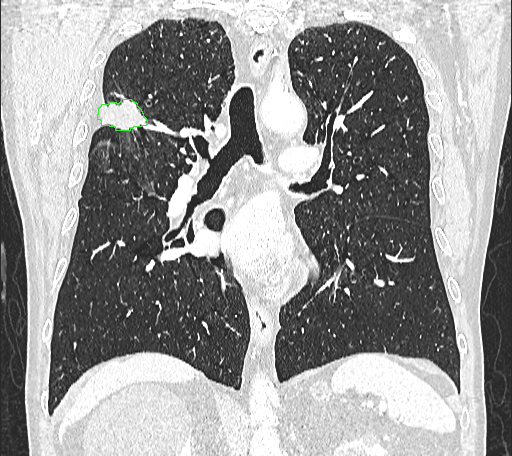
CT of the lungs, coronal reformat, lung window (level -550, width 1400 HU).
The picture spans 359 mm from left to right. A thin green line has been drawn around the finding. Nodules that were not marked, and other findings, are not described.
- Findings: This plane shows a solid mass of about 3.5 x 2.3 cm in the right upper lobe.